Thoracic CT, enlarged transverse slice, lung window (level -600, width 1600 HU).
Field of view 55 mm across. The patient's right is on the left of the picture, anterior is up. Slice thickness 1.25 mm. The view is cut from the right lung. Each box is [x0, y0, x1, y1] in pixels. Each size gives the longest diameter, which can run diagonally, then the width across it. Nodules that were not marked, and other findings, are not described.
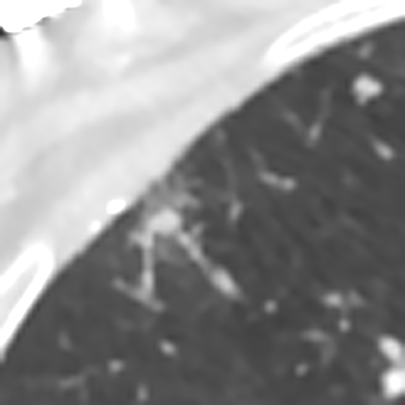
Nodule in the right lung, against the costal pleura, about 6 by 4 mm. Its bounding box is [144, 207, 182, 236].